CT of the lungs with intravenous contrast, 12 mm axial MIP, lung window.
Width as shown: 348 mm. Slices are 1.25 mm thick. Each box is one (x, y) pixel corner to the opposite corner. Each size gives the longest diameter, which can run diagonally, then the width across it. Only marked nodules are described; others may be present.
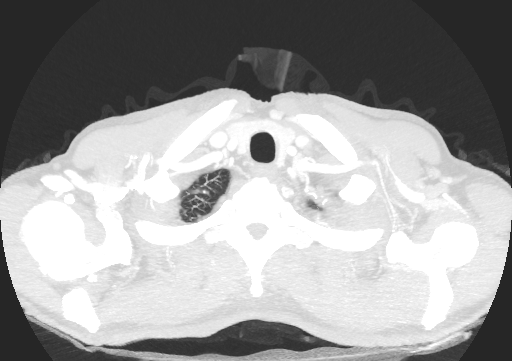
There is a solid nodule in the left upper lobe, measuring about 12 by 9 mm. It lies within (314, 181) to (326, 198).